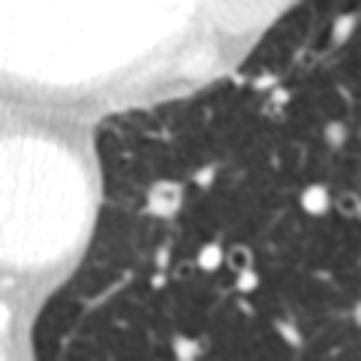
Thoracic CT, targeted transverse slice, lung window settings.
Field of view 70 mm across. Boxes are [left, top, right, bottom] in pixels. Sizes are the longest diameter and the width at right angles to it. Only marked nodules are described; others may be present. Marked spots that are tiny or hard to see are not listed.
This slice shows at least two nodules. (1) 8 mm solid nodule, within [149, 181, 180, 214]. (2) Nodule, 5 mm, away from the chest wall, within [174, 337, 197, 357].